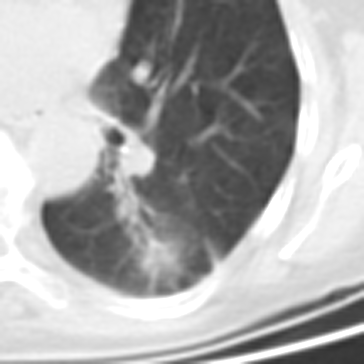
Thoracic CT, series of six magnified axial images, cranial to caudal, lung window.
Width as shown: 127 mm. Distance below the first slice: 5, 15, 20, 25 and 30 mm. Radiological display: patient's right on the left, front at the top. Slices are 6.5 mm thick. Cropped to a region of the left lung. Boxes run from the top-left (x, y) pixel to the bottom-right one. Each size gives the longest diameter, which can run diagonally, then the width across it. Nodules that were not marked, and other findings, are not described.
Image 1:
This slice shows a solid nodule of about 20 by 16 mm in the left lung. Its bounding box is (138, 236) to (191, 285).
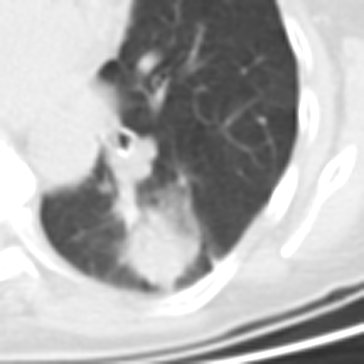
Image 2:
This slice shows a solid lung mass of about 38 by 28 mm in the left lung. It lies within (121, 182) to (201, 289).
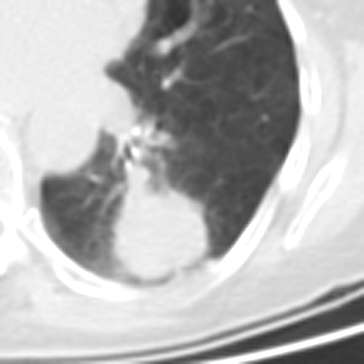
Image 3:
This slice shows a solid lung mass of about 41 by 34 mm in the left lung. It is of uniform soft-tissue density and hides the vessels within it. It lies within (115, 169) to (211, 282).
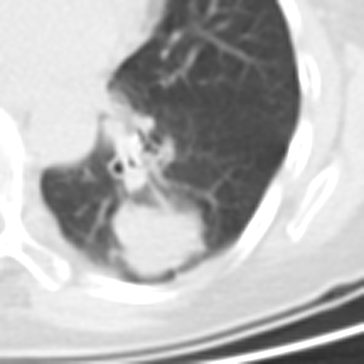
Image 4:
There is a solid lung mass in the left lung, measuring about 35 by 29 mm. Position: (115, 199) to (208, 279).
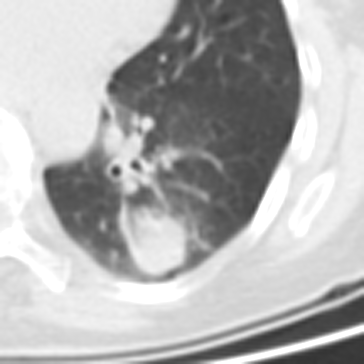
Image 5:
This slice shows a solid nodule of about 27 by 23 mm in the left lung. It lies within (131, 206) to (188, 275).
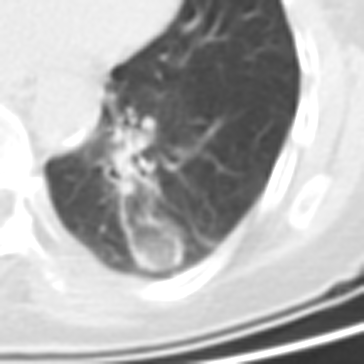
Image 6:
There is a solid nodule in the left lung, measuring about 21 by 17 mm. Its bounding box is (138, 216) to (184, 272).
Conclusion: Solid lung mass in the left lung, up to 41 mm on these images.